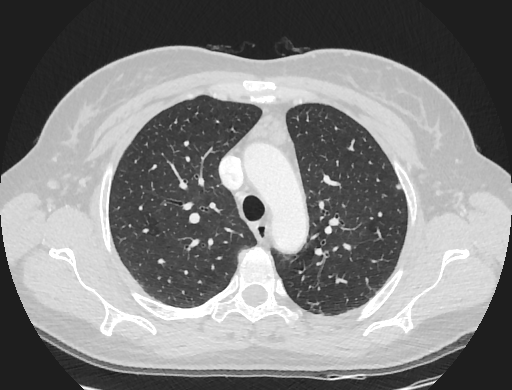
CT of the chest with intravenous contrast, axial image, lung window (level -450, width 1500 HU).
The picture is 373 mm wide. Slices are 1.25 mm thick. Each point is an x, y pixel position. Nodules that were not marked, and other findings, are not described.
- Findings: This slice shows a nodule of about 3 mm in the left upper lobe. It is larger on the slices above.
- Position: It lies at (399, 187).